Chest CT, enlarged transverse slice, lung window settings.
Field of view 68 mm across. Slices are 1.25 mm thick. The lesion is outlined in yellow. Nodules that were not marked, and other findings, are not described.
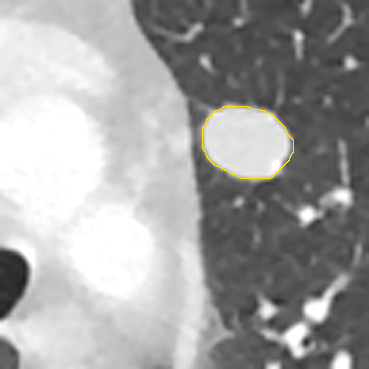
Description: An ovoid solid nodule is seen in the lung; it measures about 17 x 12 mm on this slice.
IMPRESSION: Solid nodule in the lung, 17 mm.